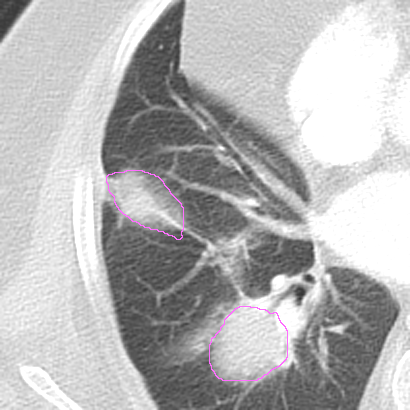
Thoracic CT, enlarged axial image, lung window settings.
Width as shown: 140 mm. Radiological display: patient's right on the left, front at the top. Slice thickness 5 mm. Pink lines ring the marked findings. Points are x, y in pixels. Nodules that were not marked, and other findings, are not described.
FINDINGS: This slice shows two pulmonary nodules. (1) Solid lesion, 32 by 16 mm, at (143, 197). (2) 29 by 24 mm solid mass, at (252, 342).
Summary: Multiple pulmonary nodules, up to 32 mm here.